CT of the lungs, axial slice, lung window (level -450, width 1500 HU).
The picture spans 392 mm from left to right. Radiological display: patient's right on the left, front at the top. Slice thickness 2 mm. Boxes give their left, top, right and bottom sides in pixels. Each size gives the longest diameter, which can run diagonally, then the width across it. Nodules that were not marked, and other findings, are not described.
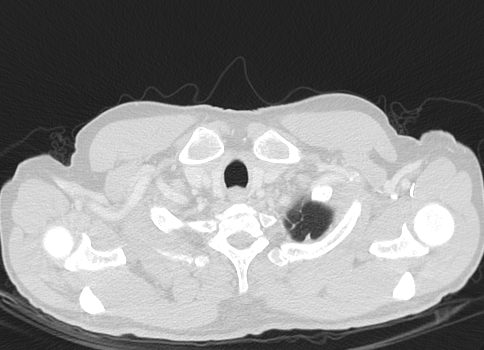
On this image: There is a solid nodule in the left upper lobe, posterior, measuring about 7 x 5 mm. It is larger on the slices below. Location on the image: left=304, top=233, right=311, bottom=240.